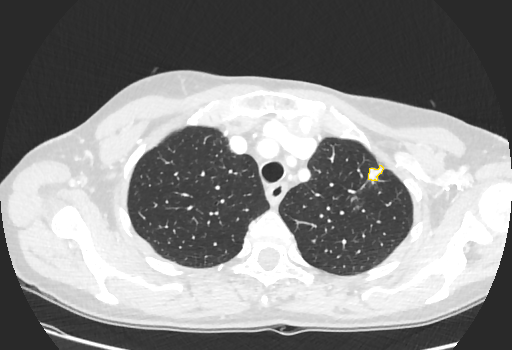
Thoracic CT, contrast-enhanced, axial slice at the level of the upper lung zones, lung window settings.
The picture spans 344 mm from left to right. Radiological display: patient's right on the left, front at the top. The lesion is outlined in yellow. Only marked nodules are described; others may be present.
FINDINGS: There is a solid lung nodule in the upper zone of the left lung, anterior, measuring about 11 x 8 mm.